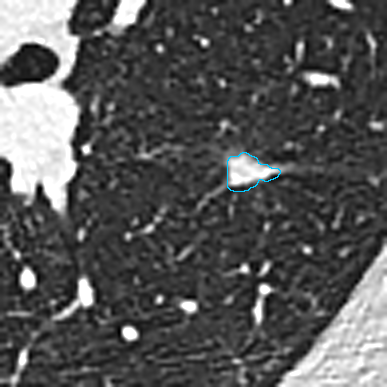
CT of the lungs, axial slice, magnified, lung window settings.
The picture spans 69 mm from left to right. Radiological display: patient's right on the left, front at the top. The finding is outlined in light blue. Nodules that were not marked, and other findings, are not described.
Findings: A solid nodule is seen in the lung, surrounded by aerated lung; it measures about 9 by 6 mm on this slice.
Impression: Solid nodule in the lung, 8 mm in average diameter.